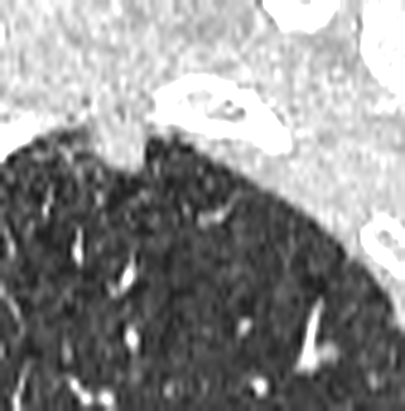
Thoracic CT, coronal reformatted image, magnified, lung window (level -500, width 1500 HU).
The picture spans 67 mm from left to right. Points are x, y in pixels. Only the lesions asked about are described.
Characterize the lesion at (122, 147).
Solid lesion, about 0.9 x 0.8 cm. It is of uniform soft-tissue density and hides the vessels within it.